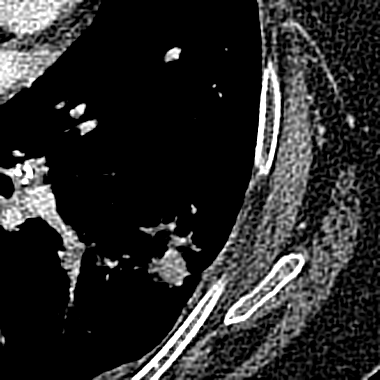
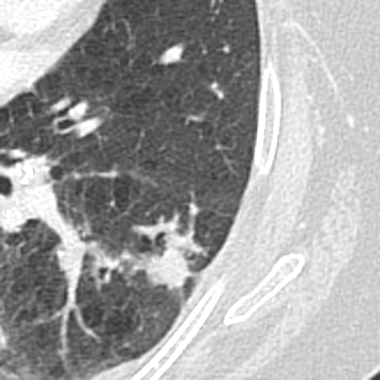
Chest CT, magnified transverse slice, mediastinal window, then lung window.
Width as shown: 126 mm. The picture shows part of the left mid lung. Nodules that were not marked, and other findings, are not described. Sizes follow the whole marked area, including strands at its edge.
Findings: This slice shows a solid lung nodule of about 24 by 21 mm in the left mid lung. It is of uniform soft-tissue density and hides the vessels within it.
Impression: 24 mm solid lung nodule in the left mid lung.